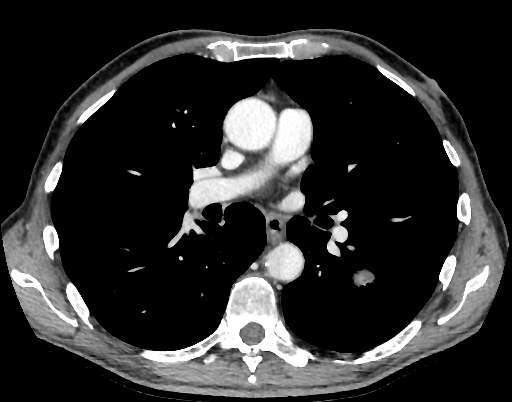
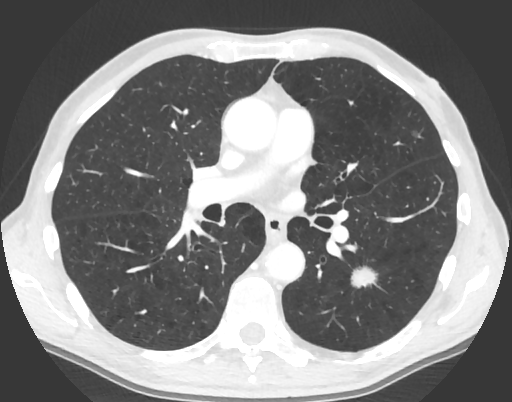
Chest CT with intravenous contrast, transverse slice, shown in a soft-tissue window and a lung window.
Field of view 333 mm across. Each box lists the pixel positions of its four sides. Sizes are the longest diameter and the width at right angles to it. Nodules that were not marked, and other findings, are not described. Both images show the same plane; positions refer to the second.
Findings: Solid nodule in the mid zone of the left lung, posterior, surrounded by aerated lung, about 2.0 x 1.6 cm. Location on the image: left=350, top=265, right=378, bottom=289.
Conclusion: Mid zone of the left lung: solid nodule, 2.0 cm.